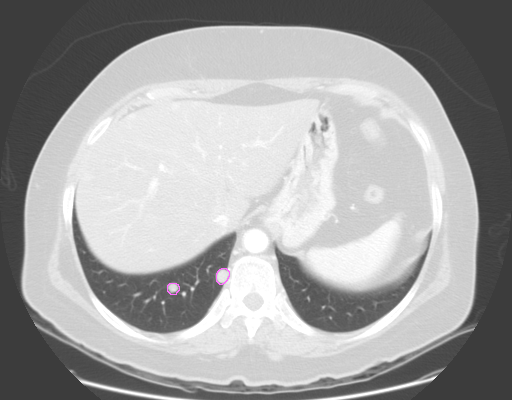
CT of the lungs with intravenous contrast, transverse slice, lung window settings.
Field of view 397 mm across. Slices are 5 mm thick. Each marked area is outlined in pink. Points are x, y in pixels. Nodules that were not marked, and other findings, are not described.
Description: Two nodules are seen on this slice. (1) Lung nodule, 0.8 x 0.8 cm, in the right lower zone, away from the chest wall, at (172, 288). (2) 1.2 x 0.9 cm lung nodule in the right lower lung, at (223, 274).
Impression: Two pulmonary nodules in the right lung, the largest 1.2 cm on this slice.